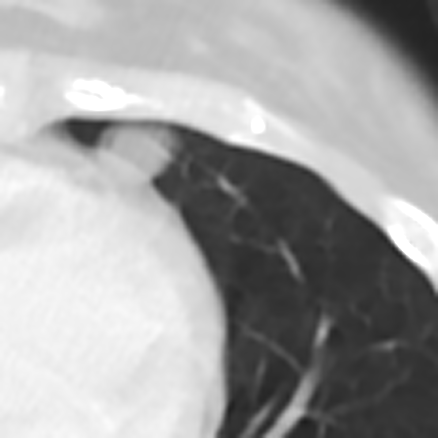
Thoracic CT, targeted axial image, lung window.
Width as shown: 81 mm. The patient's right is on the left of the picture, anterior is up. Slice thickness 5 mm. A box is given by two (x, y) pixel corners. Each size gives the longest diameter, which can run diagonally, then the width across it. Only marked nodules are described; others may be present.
FINDINGS: There is a solid nodule in the lung, measuring about 1.3 x 0.8 cm. Position: (107, 132)-(176, 173).